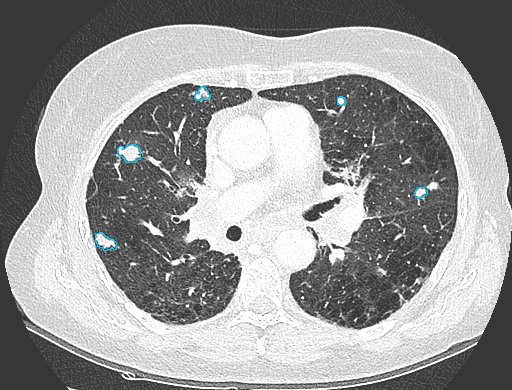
CT of the chest with intravenous contrast, transverse slice, lung window.
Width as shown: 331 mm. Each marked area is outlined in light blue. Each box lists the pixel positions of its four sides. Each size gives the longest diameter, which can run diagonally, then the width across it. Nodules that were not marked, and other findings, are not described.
There are five pulmonary nodules on this slice. (1) 1.5 x 0.8 cm nodule in the mid zone of the right lung, abutting the pleura, within left=96, top=233, right=115, bottom=249. (2) 1.5 x 1.2 cm nodule in the right mid lung, anteriorly, peripheral, within left=118, top=145, right=139, bottom=161. (3) Nodule, 0.9 x 0.8 cm, in the mid zone of the right lung, anteriorly, within left=195, top=87, right=209, bottom=99. (4) 0.5 x 0.5 cm nodule in the left mid lung, anterior, within left=338, top=97, right=344, bottom=104. (5) 0.8 x 0.6 cm nodule in the left mid zone, surrounded by aerated lung, within left=415, top=188, right=426, bottom=197.